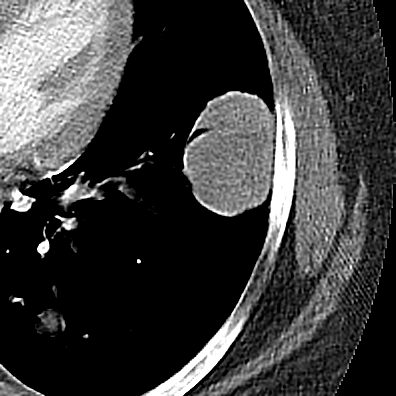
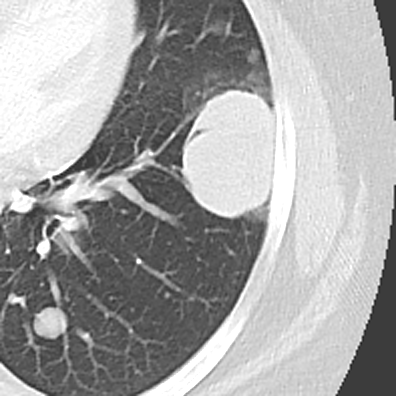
Thoracic CT, magnified axial slice, shown in a soft-tissue window and a lung window.
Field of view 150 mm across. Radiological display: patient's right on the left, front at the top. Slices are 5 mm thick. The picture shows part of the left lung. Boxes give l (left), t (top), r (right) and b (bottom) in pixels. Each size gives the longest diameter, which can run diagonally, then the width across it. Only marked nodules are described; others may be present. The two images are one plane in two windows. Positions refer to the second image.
{"findings": "This slice shows two pulmonary lesions. (1) Nodule, 16 by 14 mm, in the left lung, away from the chest wall, within l=30, t=308, r=71, b=343. (2) Solid mass, 50 by 38 mm, in the left lung, against the costal pleura, within l=181, t=86, r=280, b=216."}